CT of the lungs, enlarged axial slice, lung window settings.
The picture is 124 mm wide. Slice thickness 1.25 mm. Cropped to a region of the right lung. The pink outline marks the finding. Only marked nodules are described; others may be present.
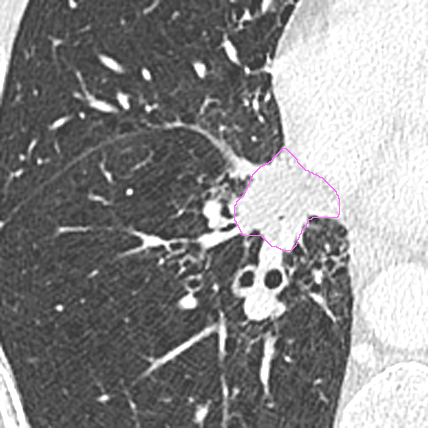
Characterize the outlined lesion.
A solid lung mass is seen in the right lung; it measures about 30 by 28 mm on this slice.
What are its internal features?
It is of uniform soft-tissue density and hides the vessels within it.